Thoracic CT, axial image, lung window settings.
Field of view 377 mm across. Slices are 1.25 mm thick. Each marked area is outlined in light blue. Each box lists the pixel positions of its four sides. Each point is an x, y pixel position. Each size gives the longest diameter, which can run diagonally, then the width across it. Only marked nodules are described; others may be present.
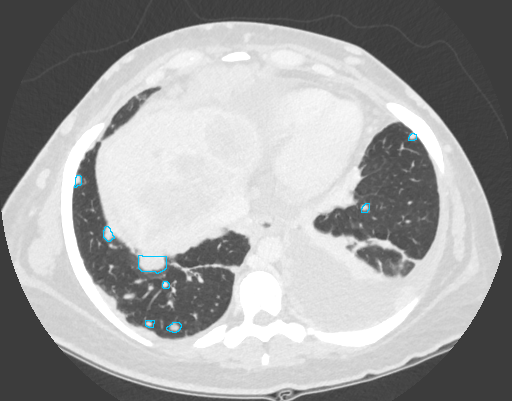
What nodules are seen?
Eight nodules are seen on this slice. (1) 8 by 4 mm pulmonary nodule in the right basal lung, at (78, 180). (2) 10 by 7 mm pulmonary nodule in the right basal lung, within left=104, top=227, right=113, bottom=240. (3) 5 mm pulmonary nodule in the right basal zone, posterior, peripheral, within left=146, top=321, right=153, bottom=326. (4) Pulmonary nodule, 21 by 16 mm, in the right basal lung, within left=139, top=256, right=165, bottom=272. (5) 5 mm pulmonary nodule in the right basal lung, posteriorly, surrounded by aerated lung, at (165, 285). (6) 10 by 6 mm pulmonary nodule in the basal zone of the right lung, posterior, within left=167, top=323, right=180, bottom=331. (7) 7 by 4 mm pulmonary nodule in the left basal lung, within left=362, top=204, right=368, bottom=211. (8) 5 mm pulmonary nodule in the basal zone of the left lung, anteriorly, in contact with the chest wall pleura, within left=409, top=134, right=415, bottom=139.